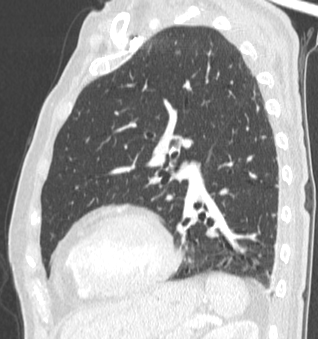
Chest CT, sagittal reconstruction, lung window (level -600, width 1600 HU).
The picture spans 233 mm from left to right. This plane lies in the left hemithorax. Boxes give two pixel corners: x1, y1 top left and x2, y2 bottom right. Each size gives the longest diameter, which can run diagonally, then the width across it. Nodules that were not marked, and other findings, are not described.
Description: Nodule in the left upper lobe, about 0.5 x 0.3 cm. Position: x1=175 y1=51 x2=181 y2=54.
Conclusion: Nodule in the left upper lobe, 0.5 cm.